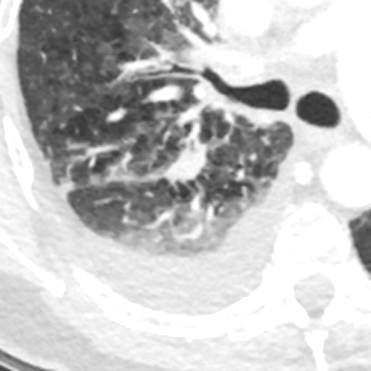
Thoracic CT, targeted axial slice, lung window.
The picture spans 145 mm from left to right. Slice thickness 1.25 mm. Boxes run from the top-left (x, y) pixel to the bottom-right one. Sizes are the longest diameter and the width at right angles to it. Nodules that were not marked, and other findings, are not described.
FINDINGS: This slice shows a solid lesion of about 2.0 x 1.2 cm in the lung. It lies within (164, 144) to (206, 183).